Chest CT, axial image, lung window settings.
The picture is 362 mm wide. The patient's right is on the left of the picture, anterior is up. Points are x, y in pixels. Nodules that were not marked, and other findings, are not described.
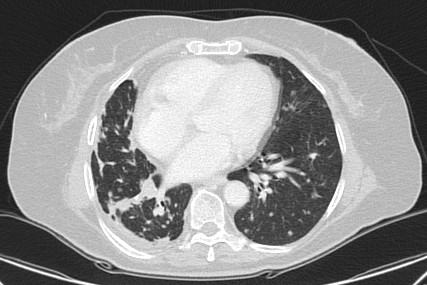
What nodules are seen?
Ten nodules are seen on this slice. (1) Nodule, 5 mm, in the left lower lung, posterior, at (246, 230). (2) 6 mm nodule in the left lower zone, posteriorly, at (251, 218). (3) Nodule, 5 mm, in the left lower lung, posterior, surrounded by aerated lung, at (271, 214). (4) 5 x 3 mm nodule in the left lung, at (278, 129). (5) Nodule, 6 mm, in the left lower lung, posteriorly, at (290, 233). (6) 4 mm nodule in the left lung, posteriorly, at (293, 215). (7) 3 mm nodule in the left lower zone, at (303, 165). (8) Nodule, 4 mm, in the lower zone of the left lung, posteriorly, subpleural, at (308, 211). (9) 7 x 5 mm nodule in the left lower lung, posteriorly, at (314, 197). (10) 5 mm nodule in the lower zone of the left lung, anteriorly, at (325, 106).